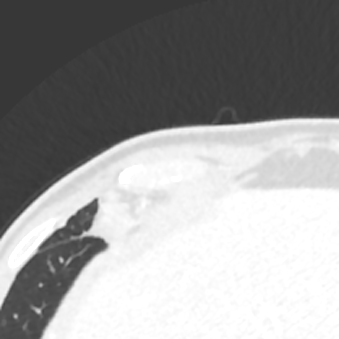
CT of the lungs, enlarged axial slice, lung window settings.
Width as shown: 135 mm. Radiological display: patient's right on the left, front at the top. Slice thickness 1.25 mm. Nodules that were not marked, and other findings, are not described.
- Findings: This slice shows a solid nodule of about 22 by 17 mm in the lung.